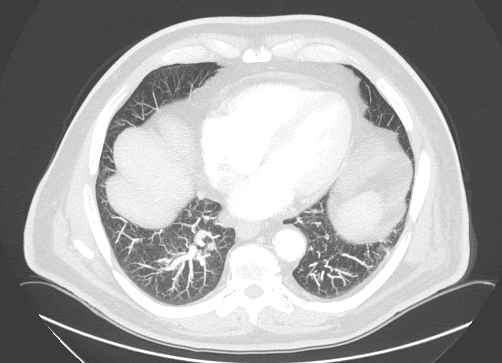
Chest CT, contrast-enhanced, axial maximum intensity projection, 12 mm slab, lung window settings.
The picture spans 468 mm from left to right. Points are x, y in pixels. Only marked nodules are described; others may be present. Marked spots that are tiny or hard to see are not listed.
On this image: There is a solid nodule in the right lower lobe, posterior, measuring about 10 by 9 mm. Location on the image: (211, 246).
Summary: Right lower lobe: solid nodule, 10 mm.